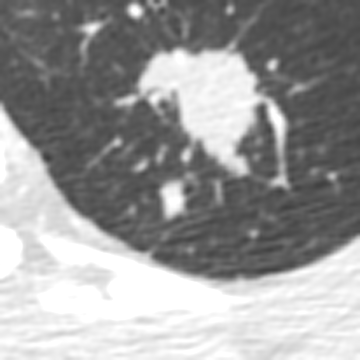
Chest CT, targeted axial image, lung window.
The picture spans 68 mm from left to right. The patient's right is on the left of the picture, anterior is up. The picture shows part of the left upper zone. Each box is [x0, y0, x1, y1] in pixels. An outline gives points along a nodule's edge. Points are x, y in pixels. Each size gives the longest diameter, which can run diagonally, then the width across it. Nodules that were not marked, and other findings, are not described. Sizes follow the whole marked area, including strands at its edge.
On this image: There are two pulmonary nodules on this slice. (1) Solid pulmonary nodule, 5 mm, in the left upper lung, within [164, 185, 181, 212]. (2) Solid pulmonary nodule, 27 x 18 mm, in the left lung, surrounded by aerated lung, outline 155,59 141,84 159,88 151,99 176,90 186,128 242,169 231,144 250,121 257,95 240,60 219,52.
IMPRESSION: Two pulmonary nodules, the largest 27 mm on this slice.